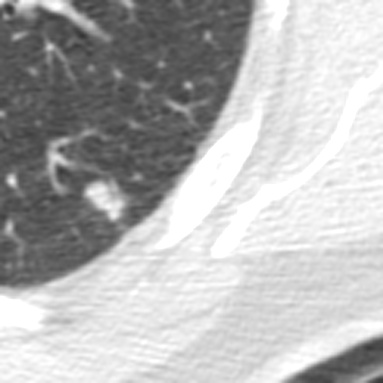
Thoracic CT, magnified axial slice, lung window.
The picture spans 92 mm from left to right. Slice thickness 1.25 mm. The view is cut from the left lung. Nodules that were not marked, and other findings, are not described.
FINDINGS: There is a solid pulmonary nodule in the left lung, measuring about 11 by 8 mm. It is larger on the slices below.